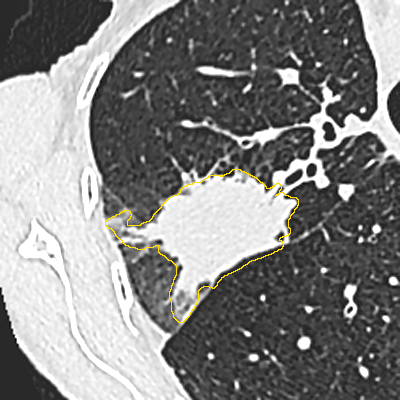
CT of the chest, magnified transverse slice, lung window settings.
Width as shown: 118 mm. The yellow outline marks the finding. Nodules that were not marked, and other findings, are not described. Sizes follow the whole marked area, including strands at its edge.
Findings: There is a group of merging nodules or irregular mass in the lung, measuring about 56 x 42 mm.